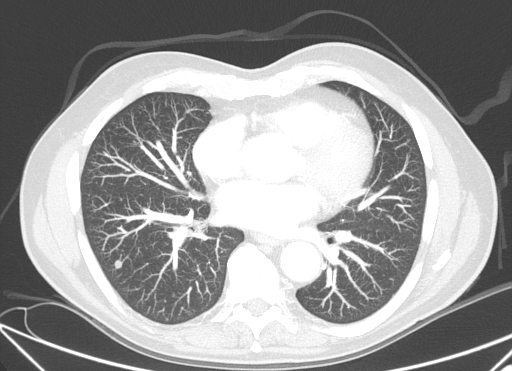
Chest CT with intravenous contrast, 9 mm axial MIP, lung window.
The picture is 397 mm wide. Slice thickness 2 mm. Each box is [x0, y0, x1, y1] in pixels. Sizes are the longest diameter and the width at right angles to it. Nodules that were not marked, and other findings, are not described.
Solid lung nodule in the right lung, posteriorly, about 7 mm. Location on the image: [115, 260, 122, 269].